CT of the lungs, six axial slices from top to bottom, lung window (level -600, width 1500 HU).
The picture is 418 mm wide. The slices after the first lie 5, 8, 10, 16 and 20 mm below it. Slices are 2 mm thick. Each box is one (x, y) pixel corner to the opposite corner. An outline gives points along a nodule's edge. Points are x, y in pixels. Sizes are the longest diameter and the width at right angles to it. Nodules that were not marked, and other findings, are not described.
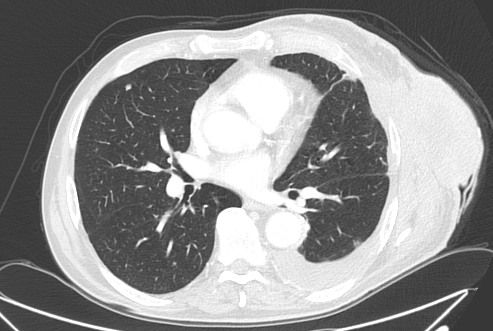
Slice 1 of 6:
Three nodules are seen on this slice. (1) Pulmonary nodule, 0.6 x 0.5 cm, in the right mid lung, anterior, close to the pleura, at (128, 87). (2) Pulmonary nodule, 0.4 x 0.3 cm, in the mid zone of the right lung, posteriorly, surrounded by aerated lung, at (174, 263). (3) 0.6 x 0.5 cm solid pulmonary nodule in the left mid zone, posteriorly, within (353, 241) to (360, 247).
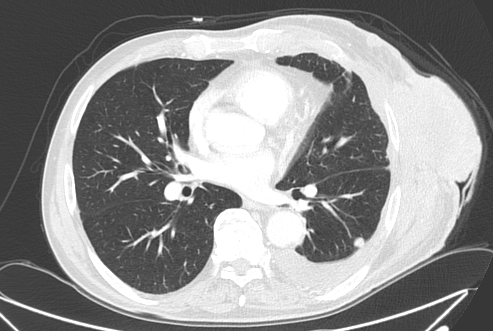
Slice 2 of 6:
There is an oval solid pulmonary nodule in the mid zone of the left lung, posterior, against the costal pleura, measuring about 1.1 x 0.8 cm. Position: (353, 238) to (364, 247).
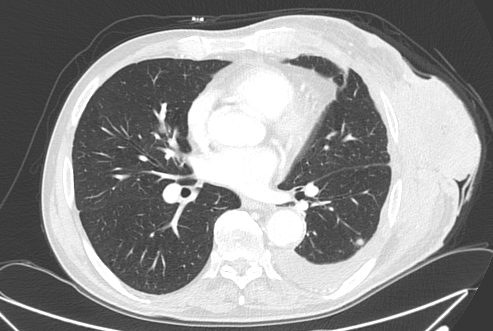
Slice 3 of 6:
Two nodules are seen on this slice. (1) Solid pulmonary nodule, 0.9 x 0.8 cm, in the right mid zone, within (159, 125) to (169, 133). (2) Solid pulmonary nodule, 0.7 x 0.6 cm, in the left mid lung, posteriorly, within (357, 239) to (364, 246).
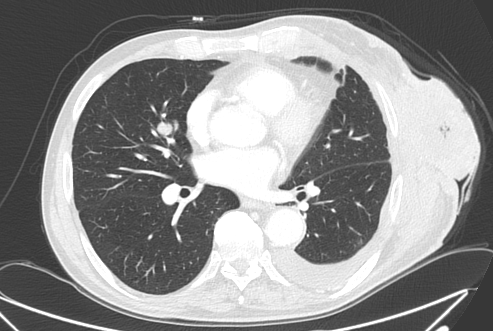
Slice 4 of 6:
Solid pulmonary nodule in the mid zone of the right lung, about 1.3 x 1.2 cm. Its edge follows 161,122 158,127 158,130 162,134 168,135 171,132 172,129 171,125 165,122.
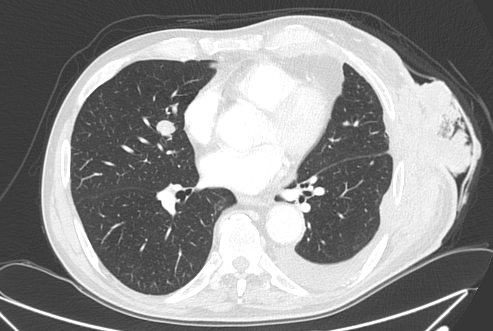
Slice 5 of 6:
There is a solid pulmonary nodule in the mid zone of the right lung, surrounded by aerated lung, measuring about 1.6 x 1.3 cm. Its outline runs through 157,125 157,130 162,135 169,136 171,133 175,131 175,127 168,121 161,121.
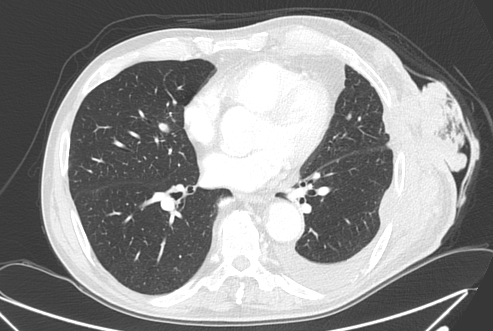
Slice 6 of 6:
There is a solid pulmonary nodule in the right mid lung, measuring about 0.5 x 0.4 cm. Position: (167, 130).
Summary: Multiple pulmonary nodules in both lungs.